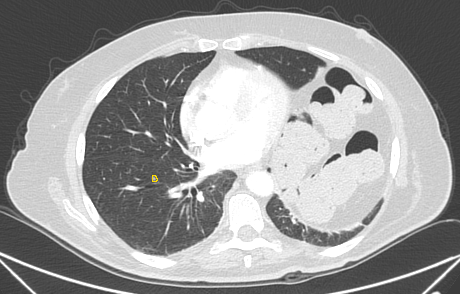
Thoracic CT, contrast-enhanced, axial image through the lower lungs, lung window (level -600, width 1600 HU).
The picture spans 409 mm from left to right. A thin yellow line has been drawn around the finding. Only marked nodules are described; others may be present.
Description: There is a nodule in the right lower lung, surrounded by aerated lung, measuring about 4 mm.
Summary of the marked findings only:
Right lower zone: nodule, 4 mm in average diameter.